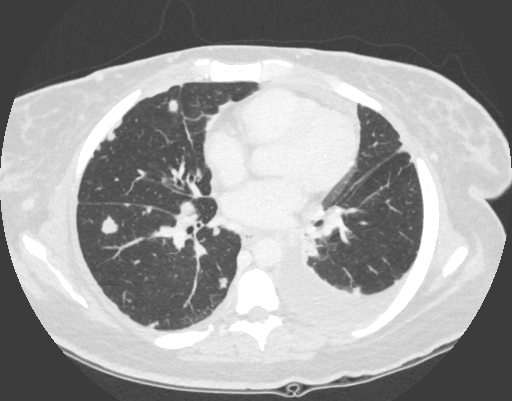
Chest CT, contrast-enhanced, axial slice, lung window.
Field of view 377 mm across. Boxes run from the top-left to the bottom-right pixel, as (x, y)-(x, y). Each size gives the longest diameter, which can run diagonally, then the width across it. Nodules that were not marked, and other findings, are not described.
Findings: This slice shows five pulmonary nodules. (1) 15 by 12 mm nodule in the right lung, away from the chest wall, within (101, 216)-(117, 236). (2) 9 by 5 mm nodule in the right lung, anterior, within (107, 132)-(116, 141). (3) 10 by 8 mm nodule in the right lung, anterior, peripheral, within (168, 101)-(178, 112). (4) Nodule, 8 mm, in the right lung, posteriorly, within (219, 279)-(227, 288). (5) 7 by 5 mm nodule in the left lung, posteriorly, within (352, 288)-(361, 294).
Summary: Five pulmonary nodules in both lungs, the largest 15 mm on this slice.